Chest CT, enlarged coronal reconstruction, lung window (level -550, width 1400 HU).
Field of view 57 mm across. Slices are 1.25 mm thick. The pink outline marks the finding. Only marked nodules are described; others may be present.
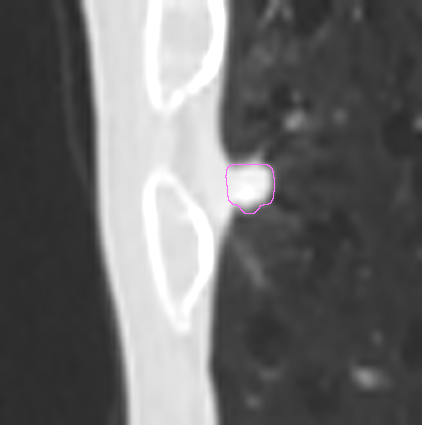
Description: There is a solid nodule in the lung, measuring about 7 mm.